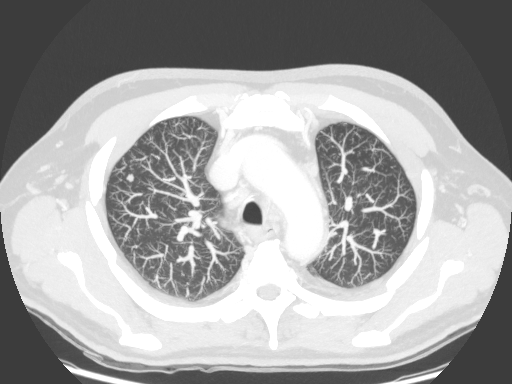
Thoracic CT, axial maximum intensity projection, 12 mm slab, lung window.
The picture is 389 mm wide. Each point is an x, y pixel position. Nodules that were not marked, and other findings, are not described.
Description: There is a nodule in the upper zone of the right lung, measuring about 0.5 x 0.4 cm. It lies at (130, 178).
IMPRESSION: Nodule in the upper zone of the right lung, 0.4 cm in average diameter.